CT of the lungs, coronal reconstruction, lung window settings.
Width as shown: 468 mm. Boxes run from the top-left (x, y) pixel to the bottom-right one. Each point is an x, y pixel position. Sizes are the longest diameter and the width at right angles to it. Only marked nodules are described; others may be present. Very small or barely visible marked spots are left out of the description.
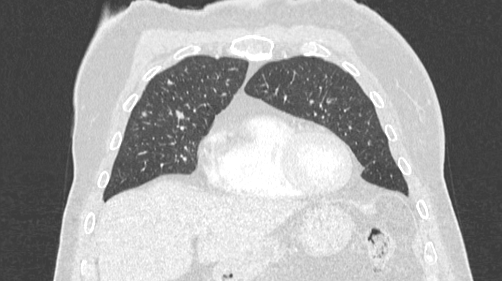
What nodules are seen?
At least two nodules are seen on this plane. (1) 6 mm nodule in the right mid lung, at (144, 113). (2) Solid nodule, 9 by 6 mm, in the right mid zone, within (176, 110) to (184, 117).